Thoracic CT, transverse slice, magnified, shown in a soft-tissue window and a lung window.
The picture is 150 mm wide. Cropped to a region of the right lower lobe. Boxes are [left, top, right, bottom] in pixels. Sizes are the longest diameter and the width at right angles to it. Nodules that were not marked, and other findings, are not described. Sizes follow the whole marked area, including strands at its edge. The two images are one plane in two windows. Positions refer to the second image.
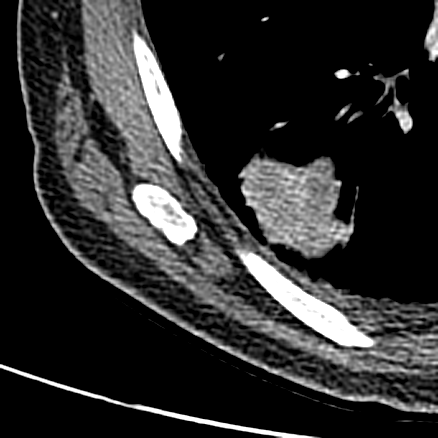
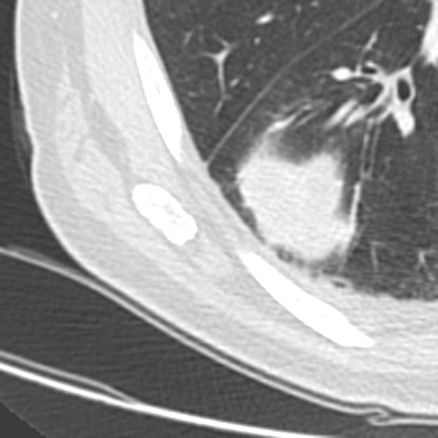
Description: An irregular solid mass is seen in the right lower lobe; it measures about 44 by 34 mm on this slice. It is of soft-tissue attenuation, about 70 HU. It lies within [240, 158, 353, 255].
Summary: Solid mass in the right lower lobe, 44 mm.